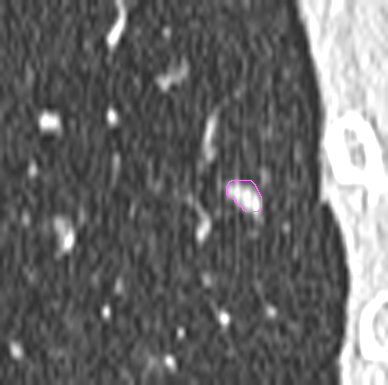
CT of the lungs, enlarged sagittal reformatted image, lung window settings.
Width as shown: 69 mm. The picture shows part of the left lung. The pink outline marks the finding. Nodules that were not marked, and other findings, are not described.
Description: There is a nodule in the left lung, measuring about 7 x 4 mm.
Impression: Nodule in the left lung, 7 mm.